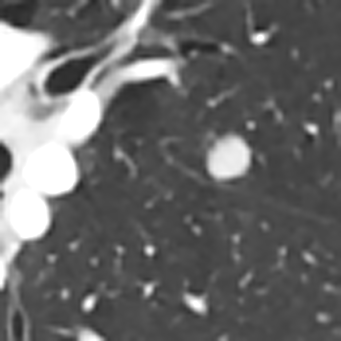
CT of the chest, series of four magnified axial images, cranial to caudal, lung window (level -550, width 1400 HU).
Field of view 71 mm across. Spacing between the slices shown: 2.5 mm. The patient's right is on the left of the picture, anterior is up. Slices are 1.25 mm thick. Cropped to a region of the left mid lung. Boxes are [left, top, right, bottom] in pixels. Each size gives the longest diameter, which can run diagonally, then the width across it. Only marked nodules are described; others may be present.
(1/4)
A rounded solid nodule is seen in the left mid zone, away from the chest wall; it measures about 1.0 x 0.9 cm on this slice. It is of uniform soft-tissue density and hides the vessels within it. Its bounding box is [212, 137, 254, 182].
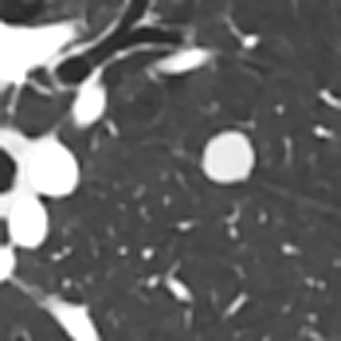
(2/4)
At this level it is about 1.1 x 1.1 cm. Location on the image: [204, 134, 254, 183].
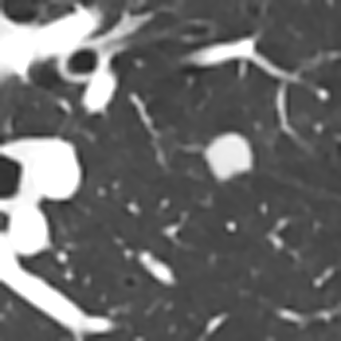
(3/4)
The nodule measures about 1.2 x 1.1 cm here. Position: [204, 133, 258, 183].
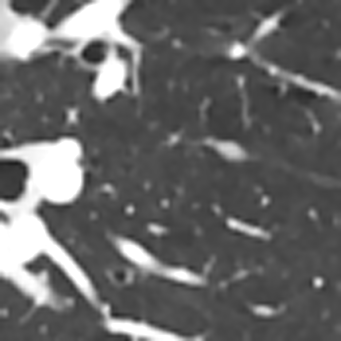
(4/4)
The nodule measures about 0.8 x 0.5 cm here. This slice passes near its lower edge. Position: [216, 141, 252, 164].
Summary: Solid nodule in the mid zone of the left lung. It is 1.2 x 1.1 cm at its widest and spans 10 mm craniocaudally.